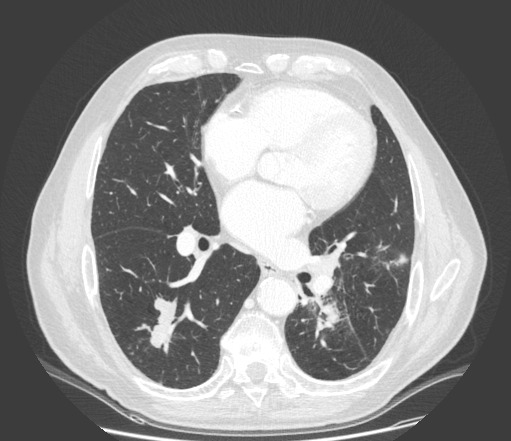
CT of the lungs, axial image, lung window (level -600, width 1600 HU).
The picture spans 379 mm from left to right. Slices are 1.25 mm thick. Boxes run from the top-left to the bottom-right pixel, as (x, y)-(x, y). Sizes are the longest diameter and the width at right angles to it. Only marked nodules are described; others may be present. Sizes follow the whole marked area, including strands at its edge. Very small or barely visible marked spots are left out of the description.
Findings: A solid mass is seen in the right lung, posterior, peripheral; it measures about 4.3 x 1.9 cm on this slice. It lies within (149, 297)-(177, 353).